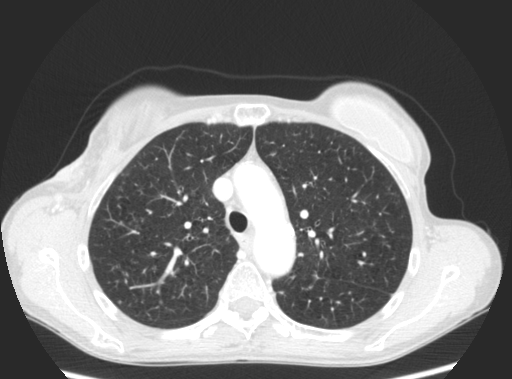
Chest CT, axial slice, lung window.
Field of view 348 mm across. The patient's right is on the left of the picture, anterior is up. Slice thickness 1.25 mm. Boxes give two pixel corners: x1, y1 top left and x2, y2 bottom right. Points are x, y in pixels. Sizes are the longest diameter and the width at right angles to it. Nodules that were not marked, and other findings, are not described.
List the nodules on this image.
This slice shows two pulmonary nodules. (1) Nodule, 0.4 x 0.3 cm, in the right upper zone, posterior, at (120, 302). (2) 0.5 x 0.4 cm nodule in the left upper lung, posteriorly, within x1=278 y1=290 x2=284 y2=295.